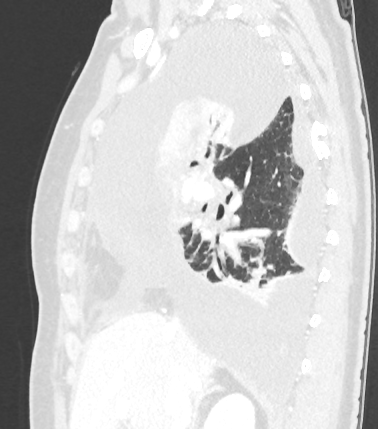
CT of the lungs, contrast-enhanced, sagittal reformatted image, lung window.
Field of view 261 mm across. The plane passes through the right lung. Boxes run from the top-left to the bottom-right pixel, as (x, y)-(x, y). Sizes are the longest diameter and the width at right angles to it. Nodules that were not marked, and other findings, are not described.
This plane shows a solid lung mass of about 52 by 38 mm in the right upper lobe. Its bounding box is (164, 99)-(233, 151). A lung mass over 3 cm is treated as cancer until proven otherwise and usually needs PET/CT and tissue sampling.